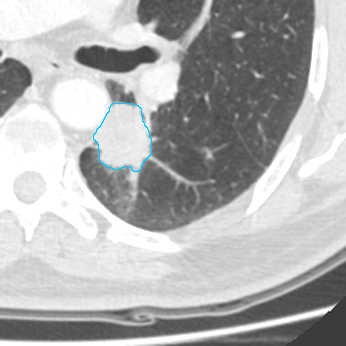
CT of the lungs, magnified transverse slice, lung window.
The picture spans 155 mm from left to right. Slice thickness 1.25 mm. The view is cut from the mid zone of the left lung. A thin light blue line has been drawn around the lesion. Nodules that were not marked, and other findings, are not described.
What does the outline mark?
A solid mass is seen in the left mid lung, against the mediastinum or hilum; it measures about 3.1 x 2.4 cm on this slice.
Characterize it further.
It is of uniform soft-tissue density and hides the vessels within it.